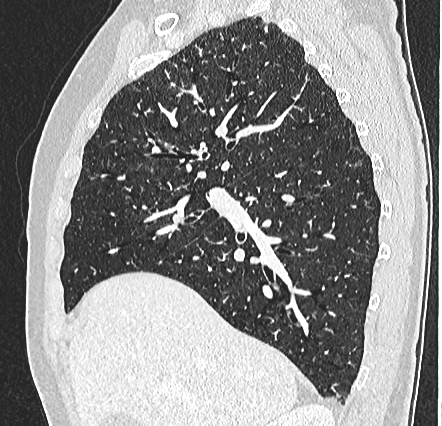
CT of the chest, sagittal reformatted image, lung window settings.
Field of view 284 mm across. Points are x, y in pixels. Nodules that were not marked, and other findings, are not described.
Description: Nodule in the upper lobe, posterior, about 0.4 x 0.2 cm. Location on the image: (266, 28).